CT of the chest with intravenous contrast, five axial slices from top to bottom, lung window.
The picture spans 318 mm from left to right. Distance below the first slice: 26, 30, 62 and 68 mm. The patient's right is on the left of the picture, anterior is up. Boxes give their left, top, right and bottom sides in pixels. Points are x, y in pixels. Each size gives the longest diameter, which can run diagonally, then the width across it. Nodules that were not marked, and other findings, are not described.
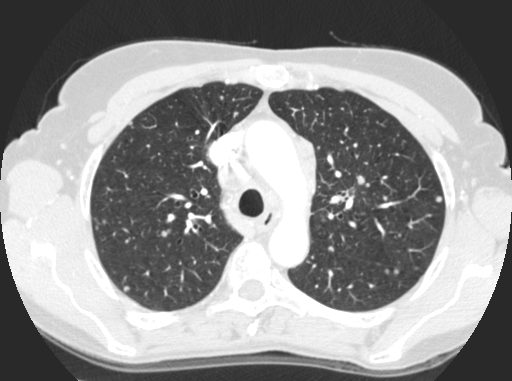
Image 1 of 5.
This slice shows two pulmonary nodules. (1) 4 mm nodule in the upper zone of the right lung, posteriorly, in contact with the chest wall pleura, at (127, 289). (2) Nodule, 4 mm, in the upper zone of the left lung, at (439, 200).
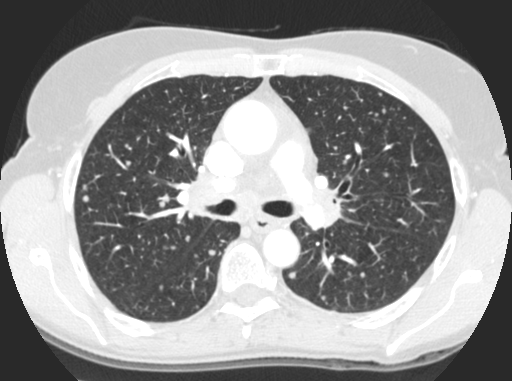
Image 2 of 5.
There are two pulmonary nodules on this slice. (1) Nodule, 4 mm, in the right mid zone, peripheral, at (85, 198). (2) Nodule, 5 mm, in the left mid lung, posteriorly, within left=289, top=272, right=295, bottom=278.
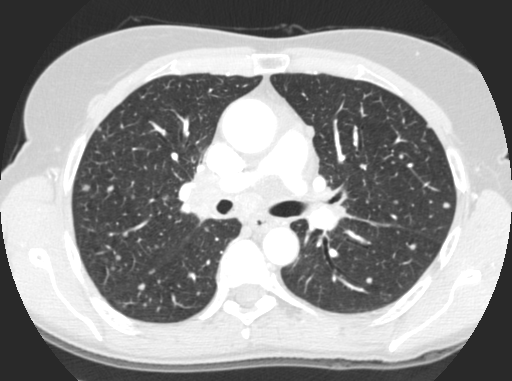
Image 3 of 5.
There are five pulmonary nodules on this slice. (1) Nodule, 4 mm, in the right mid zone, close to the pleura, at (87, 187). (2) 5 mm nodule in the right mid lung, posterior, surrounded by aerated lung, within left=138, top=284, right=144, bottom=290. (3) 4 mm nodule in the left mid zone, posterior, away from the chest wall, within left=366, top=277, right=372, bottom=283. (4) 4 mm nodule in the mid zone of the left lung, posterior, within left=409, top=245, right=415, bottom=249. (5) Nodule, 4 mm, in the left mid lung, subpleural, at (447, 206).
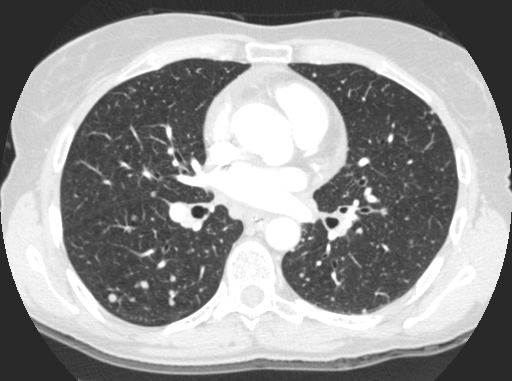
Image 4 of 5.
A nodule is seen in the right mid zone, posteriorly, subpleural; it measures about 6 mm on this slice. It lies about 5 mm from the chest wall pleura. Position: left=108, top=294, right=116, bottom=303.
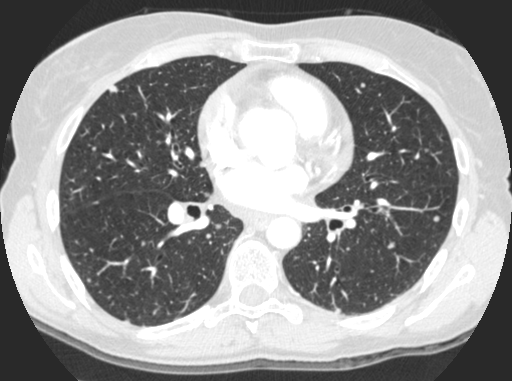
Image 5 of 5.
This slice shows two pulmonary nodules. (1) 6 mm nodule in the right lung, anteriorly, against the costal pleura, within left=109, top=85, right=117, bottom=93. (2) 4 mm nodule in the left lung, subpleural, within left=433, top=217, right=439, bottom=221.
Summary: Multiple pulmonary nodules in both lungs.